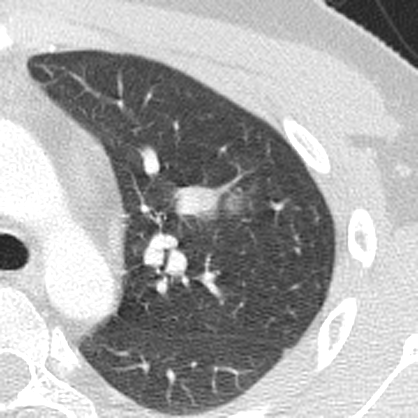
CT of the lungs, series of five magnified axial images, cranial to caudal, lung window.
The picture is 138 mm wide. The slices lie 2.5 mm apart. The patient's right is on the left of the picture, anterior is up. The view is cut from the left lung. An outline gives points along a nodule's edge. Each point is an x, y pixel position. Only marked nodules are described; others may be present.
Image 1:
A solid pulmonary nodule is seen in the left lung; it measures about 15 x 12 mm on this slice. Its outline runs through (180, 193) (179, 214) (196, 214) (218, 209) (218, 192) (184, 189).
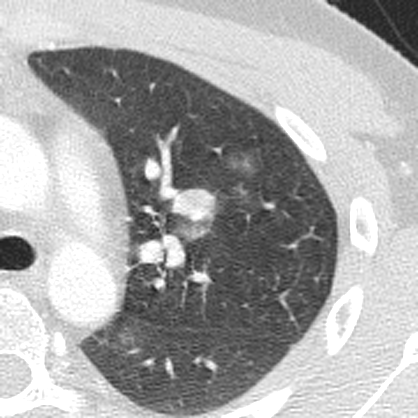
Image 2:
There is a solid pulmonary nodule in the left lung, measuring about 16 x 12 mm. Outline: (172, 210) (179, 216) (207, 218) (216, 211) (216, 192) (212, 189) (187, 189) (176, 196).
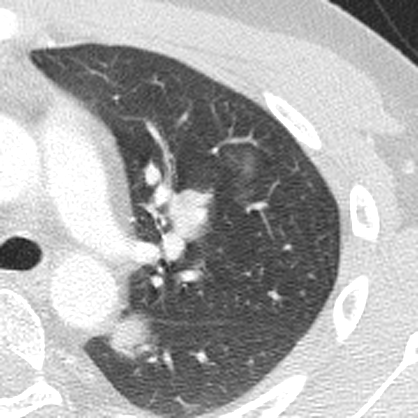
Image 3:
There are two pulmonary nodules on this slice. (1) Solid pulmonary nodule, 16 x 12 mm, in the left lung, outline (147, 316) (131, 316) (120, 324) (111, 342) (116, 352) (140, 356) (140, 345) (149, 338). (2) 17 x 14 mm solid pulmonary nodule in the left lung, outline (200, 192) (179, 196) (173, 200) (170, 223) (173, 229) (190, 241) (195, 239) (195, 232) (211, 220) (200, 208) (200, 204) (207, 199).
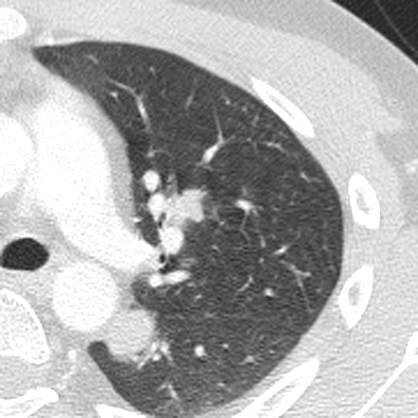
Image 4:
There are two pulmonary nodules on this slice. (1) 19 x 14 mm solid pulmonary nodule in the left lung, outline (154, 317) (142, 312) (126, 313) (111, 333) (111, 354) (116, 359) (126, 359) (136, 352) (144, 352) (149, 347) (156, 326). (2) 16 x 12 mm solid pulmonary nodule in the left lung, outline (204, 192) (191, 189) (176, 196) (167, 225) (182, 228) (189, 218) (201, 221) (200, 202).
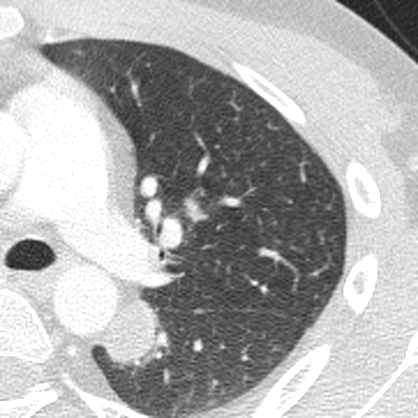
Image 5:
This slice shows two pulmonary nodules. (1) Solid pulmonary nodule, 21 x 16 mm, in the left lung, against the mediastinum or hilum, outline (146, 305) (134, 303) (122, 310) (111, 322) (104, 338) (104, 347) (120, 362) (126, 359) (142, 359) (151, 350) (156, 320). (2) 10 x 6 mm solid pulmonary nodule in the left lung, outline (186, 196) (189, 217) (193, 221) (205, 221) (206, 212) (193, 197).
Impression: Two nodules are seen on these slices in the left lung.